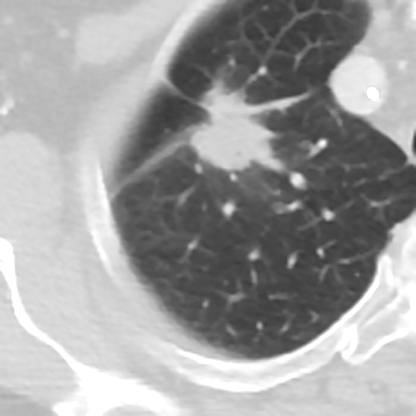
CT of the chest, axial image, magnified, lung window.
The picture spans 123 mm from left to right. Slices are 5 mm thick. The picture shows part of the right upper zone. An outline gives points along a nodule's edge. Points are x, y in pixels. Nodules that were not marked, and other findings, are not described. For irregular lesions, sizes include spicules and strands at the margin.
{"findings": "This slice shows an irregular solid lung nodule of about 2.9 x 2.0 cm in the right upper lung.", "position": "(213, 93) (214, 103) (208, 109) (214, 124) (205, 126) (193, 138) (200, 153) (225, 168) (238, 168) (251, 158) (276, 167) (263, 143) (269, 133) (252, 123) (245, 106) (231, 95)."}